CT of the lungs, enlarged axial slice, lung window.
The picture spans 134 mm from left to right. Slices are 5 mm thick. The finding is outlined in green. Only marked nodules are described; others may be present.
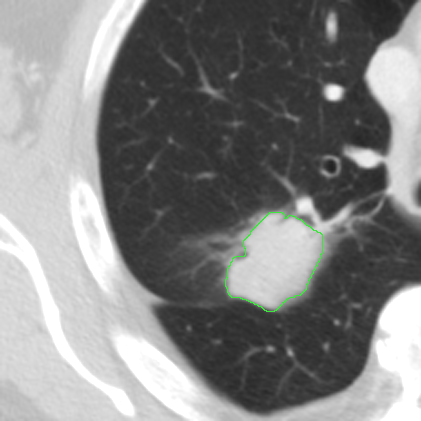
- Findings: This slice shows a solid mass of about 34 x 26 mm in the lung, away from the chest wall.
- Appearance: It is dense throughout, with no ground-glass part.
- Impression: 34 mm solid mass in the lung. A lung mass over 3 cm is treated as cancer until proven otherwise and usually needs PET/CT and tissue sampling.